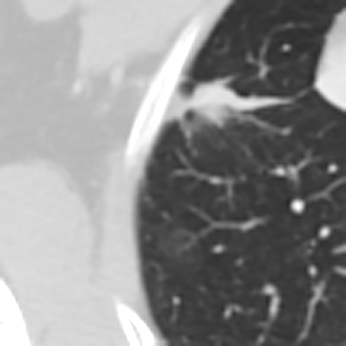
CT of the lungs, four magnified axial slices from top to bottom, lung window.
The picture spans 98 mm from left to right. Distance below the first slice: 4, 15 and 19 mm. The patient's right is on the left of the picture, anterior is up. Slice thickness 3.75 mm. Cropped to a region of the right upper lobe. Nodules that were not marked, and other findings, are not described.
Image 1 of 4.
There is a solid nodule in the right upper lobe, measuring about 1.3 x 1.2 cm.
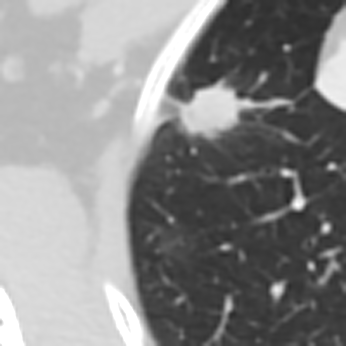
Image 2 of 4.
The nodule measures about 1.7 x 1.2 cm here.
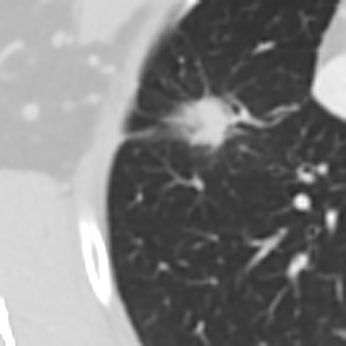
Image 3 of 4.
The nodule measures about 1.3 x 1.1 cm here.
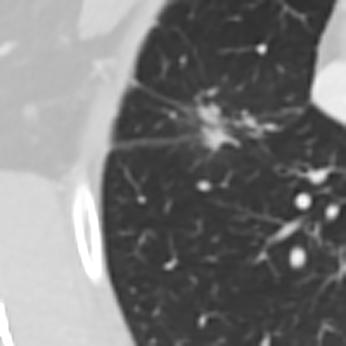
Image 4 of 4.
At this level it is about 1.3 x 0.8 cm.
Summary: Solid nodule in the right upper lobe, up to 1.7 cm on these images.